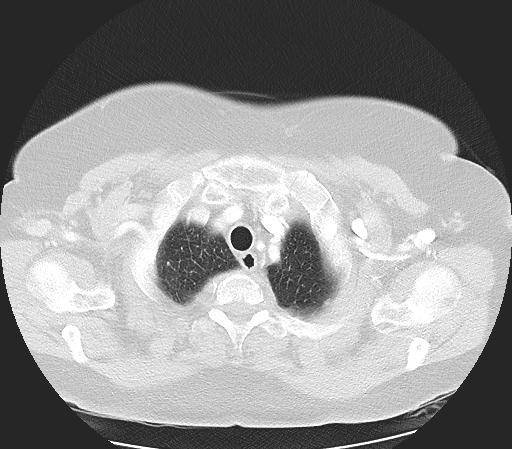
Chest CT with intravenous contrast, seven axial slices from top to bottom, lung window.
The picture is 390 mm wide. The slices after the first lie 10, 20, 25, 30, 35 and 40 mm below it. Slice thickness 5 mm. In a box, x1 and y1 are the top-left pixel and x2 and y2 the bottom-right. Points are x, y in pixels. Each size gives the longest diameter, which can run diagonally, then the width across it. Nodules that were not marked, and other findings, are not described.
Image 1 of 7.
There is a nodule in the right upper zone, subpleural, measuring about 4 x 2 mm. Location on the image: (169, 264).
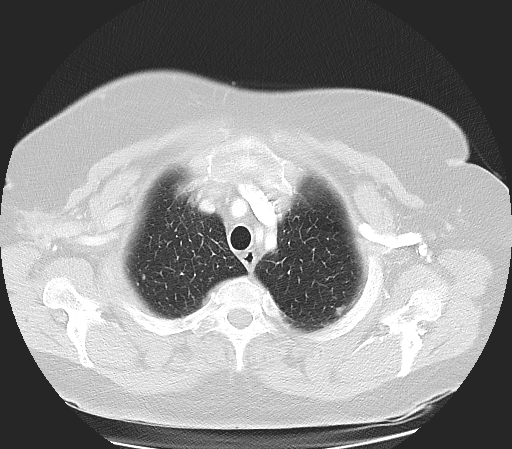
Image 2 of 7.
Three nodules are seen on this slice. (1) Nodule, 3 mm, in the right upper zone, posterior, subpleural, at (138, 284). (2) Nodule, 4 x 2 mm, in the upper zone of the right lung, posterior, close to the pleura, at (144, 277). (3) 9 x 5 mm nodule in the left upper lung, posterior, abutting the pleura, within x1=337 y1=306 x2=346 y2=314.
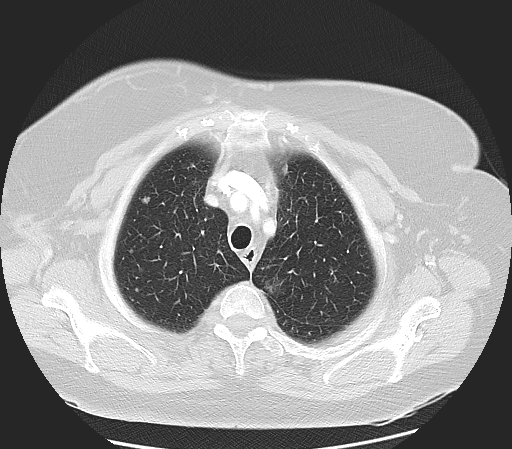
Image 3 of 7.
Three nodules are seen on this slice. (1) Nodule, 4 mm, in the right upper zone, at (131, 251). (2) Nodule, 3 mm, in the right upper zone, posterior, at (137, 290). (3) Nodule, 6 mm, in the upper zone of the right lung, peripheral, within x1=142 y1=197 x2=149 y2=203.
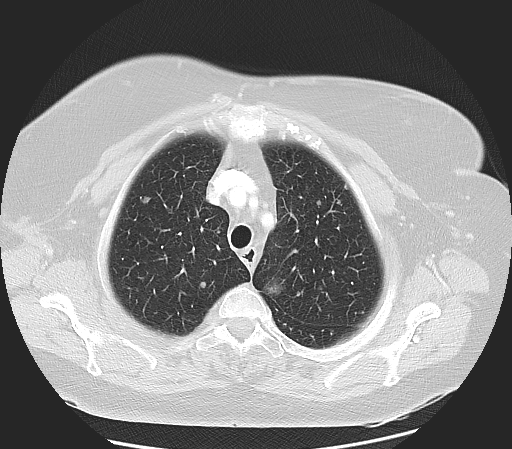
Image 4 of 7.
There are three pulmonary nodules on this slice. (1) Nodule, 6 mm, in the right upper zone, subpleural, within x1=143 y1=196 x2=149 y2=204. (2) 5 mm nodule in the right upper lung, posteriorly, away from the chest wall, at (203, 285). (3) 4 mm nodule in the left upper zone, surrounded by aerated lung, at (319, 202).
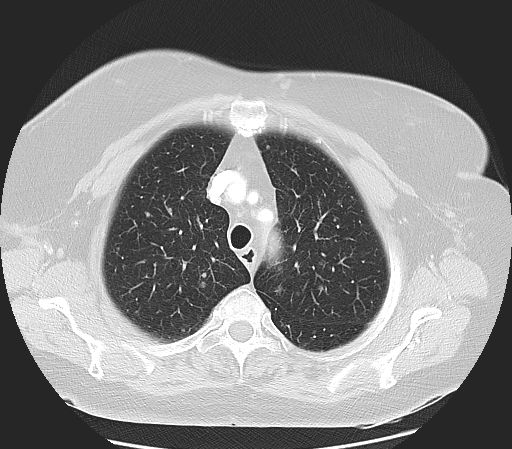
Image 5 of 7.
This slice shows three pulmonary nodules. (1) 4 mm nodule in the right upper lung, surrounded by aerated lung, at (148, 214). (2) Nodule, 4 mm, in the right upper zone, surrounded by aerated lung, at (204, 275). (3) 3 mm nodule in the upper zone of the left lung, anterior, peripheral, at (268, 147).
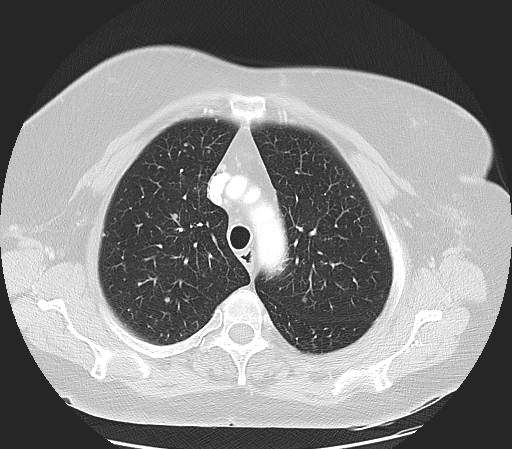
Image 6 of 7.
Five nodules are seen on this slice. (1) Nodule, 4 mm, in the right upper zone, against the costal pleura, at (104, 234). (2) Nodule, 5 mm, in the right upper zone, posterior, surrounded by aerated lung, at (168, 300). (3) 4 mm nodule in the right upper lung, surrounded by aerated lung, at (175, 216). (4) 3 mm nodule in the right upper zone, anterior, surrounded by aerated lung, at (186, 145). (5) 4 mm nodule in the upper zone of the left lung, posterior, at (305, 300).
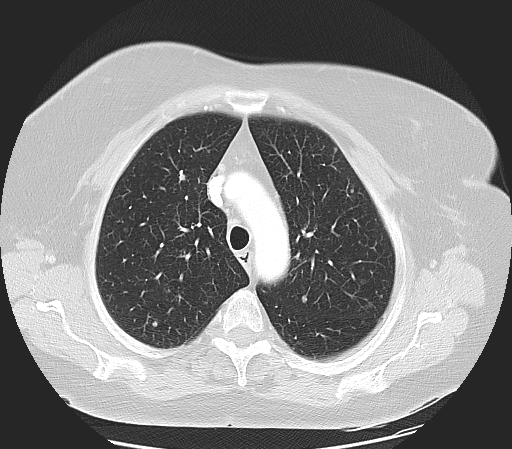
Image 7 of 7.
There are four pulmonary nodules on this slice. (1) 5 mm nodule in the right upper zone, posterior, at (155, 324). (2) 4 mm nodule in the right upper zone, anterior, surrounded by aerated lung, at (184, 177). (3) 6 x 4 mm nodule in the upper zone of the left lung, posterior, surrounded by aerated lung, at (304, 300). (4) 3 mm nodule in the left upper zone, close to the pleura, at (352, 191).
Conclusion: Multiple pulmonary nodules in both lungs.